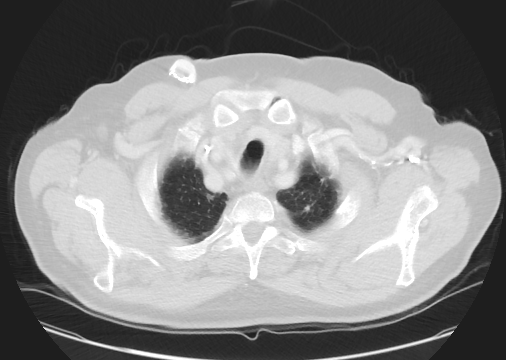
CT of the lungs, contrast-enhanced, six axial slices from top to bottom, lung window.
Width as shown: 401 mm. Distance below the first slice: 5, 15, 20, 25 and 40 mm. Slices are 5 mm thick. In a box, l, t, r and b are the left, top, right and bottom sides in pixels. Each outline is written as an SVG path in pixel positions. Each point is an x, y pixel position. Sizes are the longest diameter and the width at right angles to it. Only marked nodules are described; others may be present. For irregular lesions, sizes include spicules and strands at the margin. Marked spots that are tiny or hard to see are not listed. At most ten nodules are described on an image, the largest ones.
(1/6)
Two nodules are seen on this slice. (1) Nodule, 0.7 x 0.6 cm, in the right upper lung, within l=206, t=193, r=214, b=201. (2) 0.6 x 0.5 cm nodule in the left upper lung, at (308, 208).
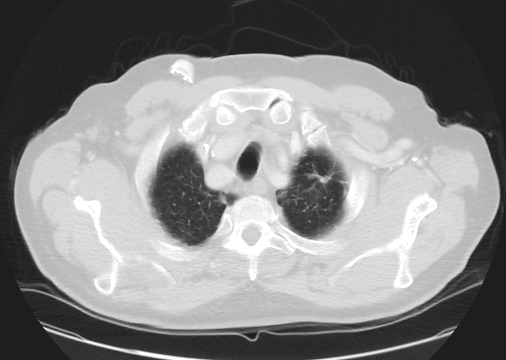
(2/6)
Two nodules are seen on this slice. (1) Nodule, 0.8 x 0.6 cm, in the upper zone of the right lung, within l=220, t=196, r=227, b=206. (2) 0.9 x 0.7 cm nodule in the upper zone of the left lung, within l=320, t=176, r=330, b=183.
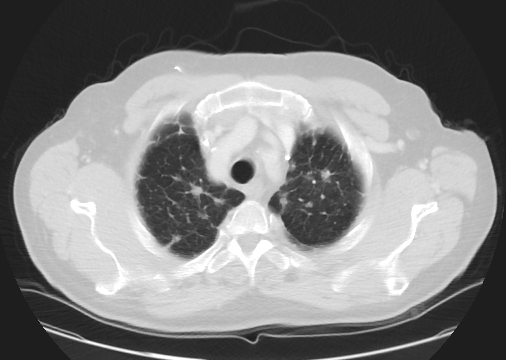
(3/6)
There are nine pulmonary nodules on this slice. (1) Nodule, 0.8 x 0.6 cm, in the upper zone of the right lung, posterior, abutting the pleura, within l=172, t=236, r=181, b=242. (2) Nodule, 1.1 x 0.8 cm, in the right upper lung, surrounded by aerated lung, within l=191, t=187, r=204, b=196. (3) 0.8 x 0.6 cm nodule in the upper zone of the right lung, within l=199, t=213, r=208, b=219. (4) 0.7 x 0.6 cm nodule in the right upper lung, within l=215, t=198, r=224, b=204. (5) 0.8 x 0.6 cm nodule in the left upper zone, within l=280, t=197, r=288, b=206. (6) Nodule, 0.8 x 0.5 cm, in the left upper zone, abutting the mediastinal or hilar structures, within l=289, t=163, r=296, b=173. (7) 0.7 x 0.6 cm nodule in the left upper zone, surrounded by aerated lung, within l=303, t=200, r=312, b=207. (8) Nodule, 0.5 x 0.4 cm, in the left upper lung, anterior, close to the pleura, at (315, 142). (9) 1.3 x 0.9 cm nodule in the left upper zone, within l=321, t=167, r=331, b=183.
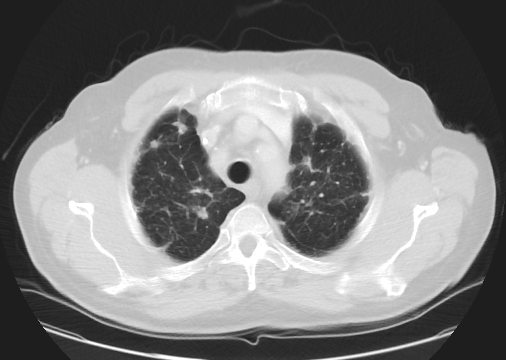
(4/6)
There are seven pulmonary nodules on this slice. (1) 0.8 x 0.6 cm nodule in the right upper zone, anterior, peripheral, within l=150, t=141, r=159, b=148. (2) 1.2 x 1.0 cm nodule in the right upper lung, anteriorly, within l=174, t=123, r=187, b=136. (3) Nodule, 1.7 x 1.0 cm, in the right upper zone, surrounded by aerated lung, outline M192 207L195 213L201 219H209V213L204 206Z. (4) Nodule, 1.1 x 0.9 cm, in the left upper lung, abutting the mediastinal or hilar structures, within l=280, t=186, r=293, b=196. (5) 0.7 x 0.5 cm nodule in the left upper lung, abutting the mediastinal or hilar structures, within l=289, t=164, r=297, b=170. (6) Nodule, 1.0 x 0.7 cm, in the left upper zone, surrounded by aerated lung, within l=302, t=155, r=310, b=165. (7) 0.8 x 0.5 cm nodule in the left upper zone, anteriorly, within l=310, t=124, r=316, b=134.
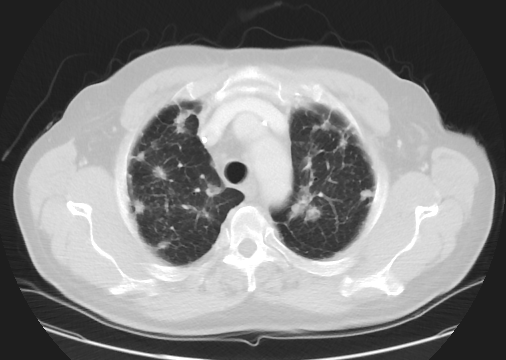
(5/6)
This slice shows at least 11 lesions. (1) Nodule, 1.2 x 0.9 cm, in the right upper zone, against the costal pleura, within l=133, t=201, r=144, b=213. (2) 1.4 x 0.9 cm nodule in the upper zone of the right lung, away from the chest wall, outline M152 169V172L160 178L166 179L167 175L161 166L157 165Z. (3) Nodule, 1.1 x 0.7 cm, in the right upper lung, posterior, within l=158, t=241, r=171, b=248. (4) Irregular nodule or cluster of touching nodules, 2.3 x 1.2 cm, in the right upper lung, anteriorly, subpleural, outline M193 110L187 109L180 111L174 120V123L176 125L177 134L184 131L185 122L191 115L195 113Z. (5) 1.1 x 0.9 cm nodule in the upper zone of the right lung, within l=197, t=209, r=210, b=219. (6) Nodule, 1.5 x 1.2 cm, in the upper zone of the right lung, outline M205 192L209 198L222 192L223 188H219L210 184H207Z. (7) Group of merging nodules or irregular mass, 3.3 x 2.8 cm, in the left upper zone, outline M310 185L299 187L295 201L290 207L288 220L297 219L304 214L306 215L304 221H312L321 217L319 210L309 206L314 198L309 191Z. (8) Irregular nodule or cluster of touching nodules, 1.7 x 0.7 cm, in the upper zone of the left lung, anterior, outline M331 125L327 122H324L322 125H314L311 130L314 131L317 127H320L321 129L326 130Z. (9) 1.0 x 0.8 cm nodule in the left upper zone, anterior, within l=339, t=137, r=347, b=149. (10) 1.4 x 1.0 cm nodule in the left upper zone, abutting the pleura, outline M372 192L368 189L362 190L360 192V198L358 202H362L371 198L373 196Z.
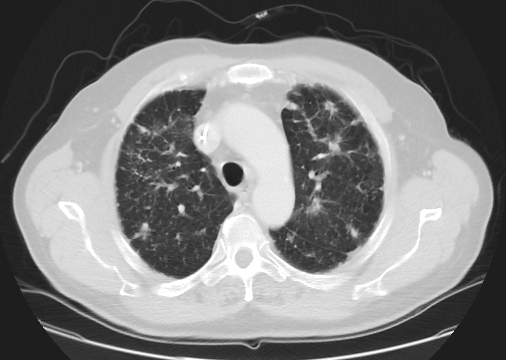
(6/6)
At least 11 nodules are seen on this slice. (1) Cluster of touching nodules or irregular nodule, 2.0 x 1.0 cm, in the right upper lung, posteriorly, close to the pleura, outline M148 219L143 223L141 226V229L133 237V239L142 237L145 240L148 237L149 232Z. (2) 1.3 x 0.7 cm nodule in the right upper lung, within l=161, t=144, r=174, b=154. (3) 0.8 x 0.5 cm nodule in the upper zone of the right lung, surrounded by aerated lung, within l=195, t=191, r=203, b=198. (4) Nodule, 0.7 x 0.5 cm, in the left upper zone, posterior, within l=286, t=235, r=293, b=242. (5) Nodule, 0.8 x 0.7 cm, in the upper zone of the left lung, anteriorly, within l=287, t=102, r=297, b=110. (6) 2.0 x 1.3 cm nodule in the upper zone of the left lung, outline M319 196L315 197L313 201L306 207L305 210L306 217L308 214H320L321 213V203Z. (7) 1.3 x 0.6 cm nodule in the left upper lung, away from the chest wall, outline M329 172L326 171L324 174L314 178L316 180H321L325 178Z. (8) Nodule, 1.5 x 0.9 cm, in the left upper zone, anterior, peripheral, outline M323 101L326 108L331 113V115L335 110L337 112L338 111L336 106L329 100Z. (9) 1.8 x 1.4 cm irregular nodule or cluster of touching nodules in the upper zone of the left lung, anteriorly, outline M341 135L340 136L337 135V138L334 141H329L327 143V147L330 155L341 152L339 143L342 140Z. (10) 1.0 x 0.7 cm nodule in the upper zone of the left lung, posterior, within l=350, t=228, r=358, b=238.
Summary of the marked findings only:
These slices show multiple lesions in both lungs.